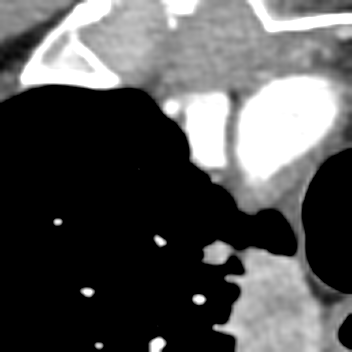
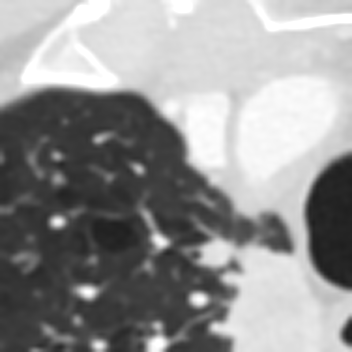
Chest CT, magnified axial image, shown in a soft-tissue window and a lung window.
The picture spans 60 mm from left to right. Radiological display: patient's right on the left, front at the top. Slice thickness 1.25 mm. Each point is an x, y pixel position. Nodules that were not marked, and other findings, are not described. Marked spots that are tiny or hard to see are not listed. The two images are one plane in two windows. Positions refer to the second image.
Description: Nodule in the lung, about 5 mm. It lies at (220, 256).
Conclusion: Nodule in the lung, 5 mm.